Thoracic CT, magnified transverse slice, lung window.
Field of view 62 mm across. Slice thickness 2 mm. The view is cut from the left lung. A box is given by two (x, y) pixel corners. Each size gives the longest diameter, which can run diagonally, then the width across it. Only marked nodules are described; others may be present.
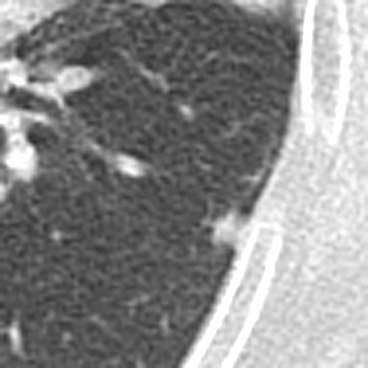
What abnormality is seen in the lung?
Solid pulmonary nodule in the left lung, about 0.7 x 0.6 cm.
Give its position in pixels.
Position: (215, 212)-(246, 250).